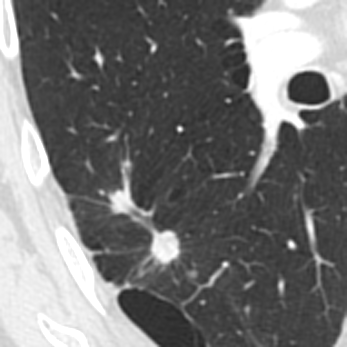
Thoracic CT, targeted axial image, lung window (level -550, width 1400 HU).
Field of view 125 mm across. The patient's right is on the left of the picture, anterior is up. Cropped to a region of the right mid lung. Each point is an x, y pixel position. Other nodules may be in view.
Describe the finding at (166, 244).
Solid nodule in the mid zone of the right lung, about 14 x 12 mm. It is dense throughout, with no ground-glass part.
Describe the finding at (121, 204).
Cluster of touching nodules or irregular nodule in the right mid zone, about 15 x 9 mm.